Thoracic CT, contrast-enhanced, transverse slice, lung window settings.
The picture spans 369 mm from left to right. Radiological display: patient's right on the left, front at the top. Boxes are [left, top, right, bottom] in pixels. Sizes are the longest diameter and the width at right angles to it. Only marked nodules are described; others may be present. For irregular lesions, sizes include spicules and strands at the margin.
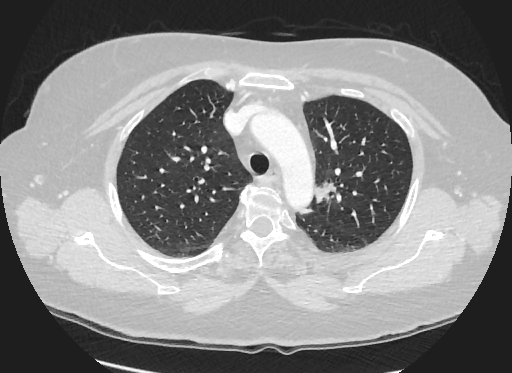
- Findings: This slice shows a lobulated or irregular solid nodule of about 1.7 x 1.4 cm in the left upper lobe.
- Appearance: It is of uniform soft-tissue density and hides the vessels within it.
- Position: [315, 183, 335, 203].
- Impression: Left upper lobe: solid nodule, 1.7 cm.